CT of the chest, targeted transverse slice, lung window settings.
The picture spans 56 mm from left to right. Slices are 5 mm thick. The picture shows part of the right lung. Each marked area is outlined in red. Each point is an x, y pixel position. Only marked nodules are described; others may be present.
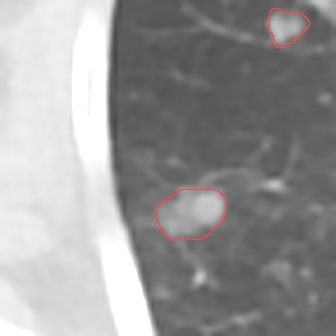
{"findings": "There are two pulmonary nodules on this slice. (1) Pulmonary nodule, 11 by 8 mm, in the right lung, close to the pleura, at (190, 214). (2) Pulmonary nodule, 6 mm, in the right lung, surrounded by aerated lung, at (286, 27).", "impression": "Two pulmonary nodules, the largest 11 mm on this slice."}